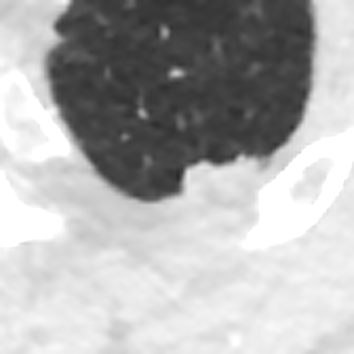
CT of the chest, axial image, magnified, lung window settings.
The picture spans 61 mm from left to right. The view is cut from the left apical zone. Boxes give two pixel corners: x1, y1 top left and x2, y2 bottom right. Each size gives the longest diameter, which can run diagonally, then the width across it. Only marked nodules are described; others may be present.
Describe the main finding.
This slice shows a solid lesion of about 1.4 x 0.5 cm in the left apical lung.
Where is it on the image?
Position: x1=185 y1=156 x2=260 y2=189.